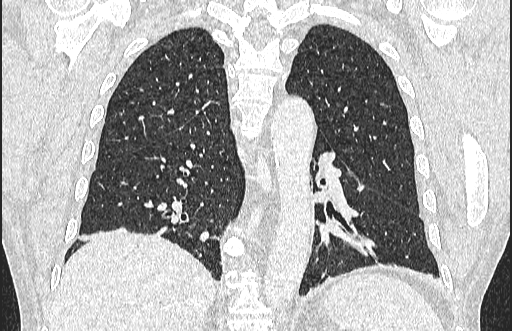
Thoracic CT with intravenous contrast, coronal reconstruction, lung window.
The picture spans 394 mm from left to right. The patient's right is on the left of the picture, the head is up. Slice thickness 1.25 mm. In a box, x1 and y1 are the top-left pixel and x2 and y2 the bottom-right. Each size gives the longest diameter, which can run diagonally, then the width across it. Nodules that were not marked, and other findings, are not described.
There is a solid pulmonary nodule in the left mid zone, measuring about 5 mm. It is dense throughout, with no ground-glass part. Location on the image: x1=358 y1=187 x2=364 y2=190.